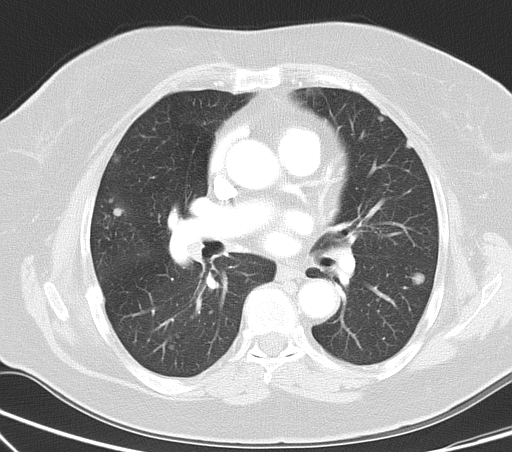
Chest CT, seven axial slices from top to bottom, lung window settings.
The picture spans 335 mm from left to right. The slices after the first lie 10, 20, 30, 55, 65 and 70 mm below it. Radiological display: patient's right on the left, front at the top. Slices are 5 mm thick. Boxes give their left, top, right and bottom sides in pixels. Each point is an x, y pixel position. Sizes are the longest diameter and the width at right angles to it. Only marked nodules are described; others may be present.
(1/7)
There are six pulmonary nodules on this slice. (1) 5 mm nodule in the right mid lung, subpleural, within left=108, top=198, right=114, bottom=203. (2) 8 mm nodule in the mid zone of the right lung, within left=112, top=207, right=122, bottom=217. (3) 6 mm nodule in the right mid zone, posteriorly, surrounded by aerated lung, within left=167, top=344, right=176, bottom=351. (4) 4 mm nodule in the left mid zone, anteriorly, at (381, 120). (5) 6 x 4 mm nodule in the left mid lung, anteriorly, abutting the pleura, within left=405, top=140, right=411, bottom=149. (6) 10 x 9 mm nodule in the mid zone of the left lung, close to the pleura, within left=411, top=272, right=426, bottom=286.
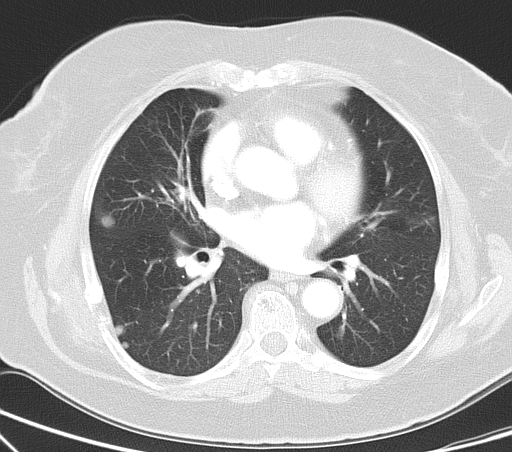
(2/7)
Three nodules are seen on this slice. (1) 10 x 8 mm nodule in the right mid zone, peripheral, within left=101, top=215, right=114, bottom=227. (2) Nodule, 8 x 6 mm, in the right mid zone, posteriorly, against the costal pleura, within left=115, top=324, right=123, bottom=336. (3) Nodule, 5 mm, in the right lung, posterior, in contact with the chest wall pleura, within left=122, top=341, right=128, bottom=348.
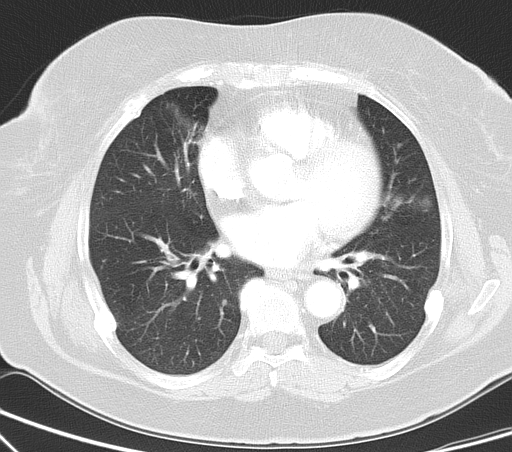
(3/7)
This slice shows a nodule of about 5 mm in the right lung, posteriorly. Location on the image: (225, 302).
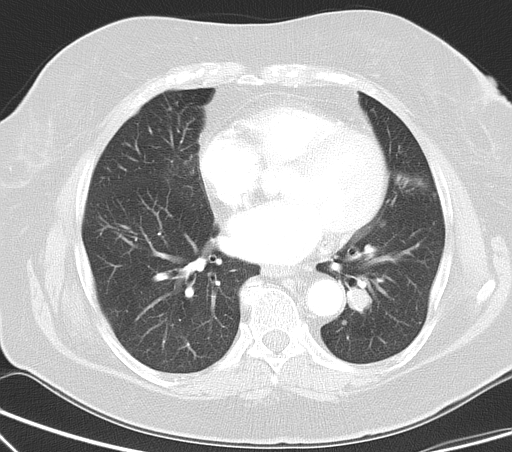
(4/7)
There are two pulmonary nodules on this slice. (1) Nodule, 5 mm, in the left lower zone, posterior, at (345, 321). (2) 18 x 15 mm solid nodule in the left lower lung, posteriorly, within left=347, top=288, right=371, bottom=312.
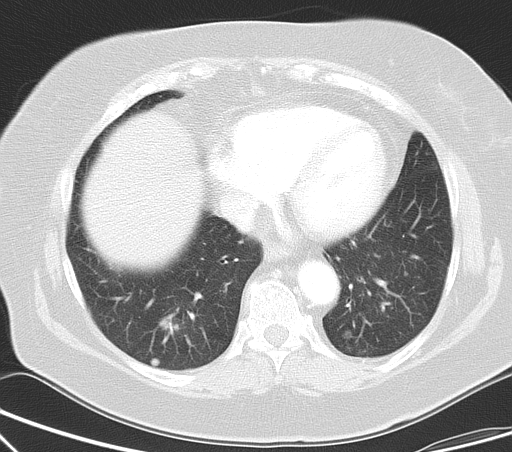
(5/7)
There are three pulmonary nodules on this slice. (1) 7 mm nodule in the basal zone of the right lung, posteriorly, against the costal pleura, within left=150, top=358, right=159, bottom=366. (2) Solid nodule, 8 mm, in the right basal zone, posterior, within left=160, top=319, right=170, bottom=330. (3) Nodule, 4 mm, in the basal zone of the left lung, surrounded by aerated lung, at (405, 273).
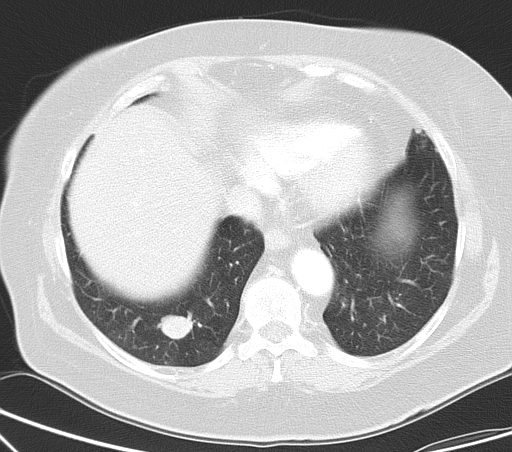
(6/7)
This slice shows a solid nodule of about 22 x 17 mm in the right basal lung, posteriorly, away from the chest wall. It is dense throughout, with no ground-glass part. Its bounding box is left=160, top=316, right=193, bottom=339.
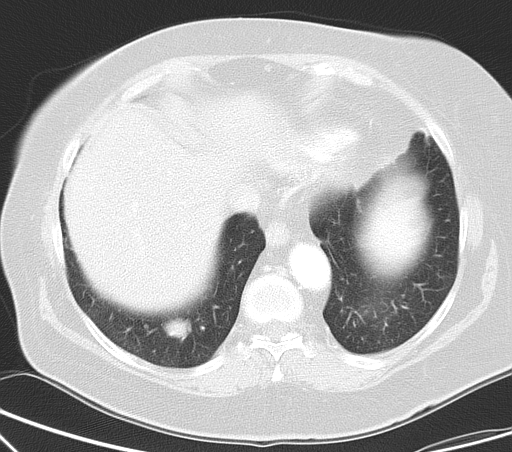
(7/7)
This slice shows two pulmonary nodules. (1) Nodule, 4 mm, in the basal zone of the right lung, posterior, at (147, 327). (2) Solid nodule, 20 x 13 mm, in the basal zone of the right lung, posteriorly, away from the chest wall, within left=162, top=318, right=191, bottom=338.
Summary: Multiple pulmonary nodules in both lungs.